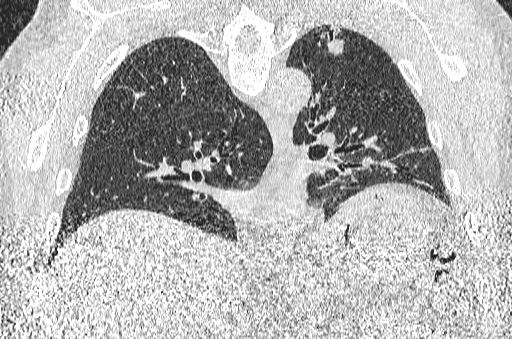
Thoracic CT, coronal reconstruction, lung window settings.
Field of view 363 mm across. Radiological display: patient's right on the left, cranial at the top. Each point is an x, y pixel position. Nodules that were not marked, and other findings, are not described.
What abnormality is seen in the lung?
A solid pulmonary nodule is seen in the left lung; it measures about 12 x 12 mm on this plane.
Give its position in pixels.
Location on the image: (336, 46).